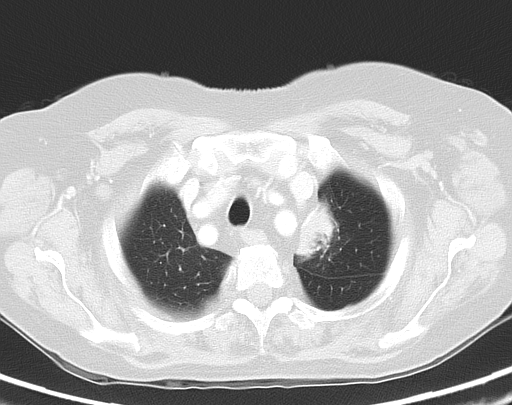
CT of the chest, contrast-enhanced, axial slice, lung window.
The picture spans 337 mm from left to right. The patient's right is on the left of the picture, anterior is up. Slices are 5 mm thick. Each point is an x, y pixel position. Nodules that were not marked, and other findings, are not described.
Solid mass in the left upper lobe, about 3.9 x 2.0 cm. It lies at (316, 231).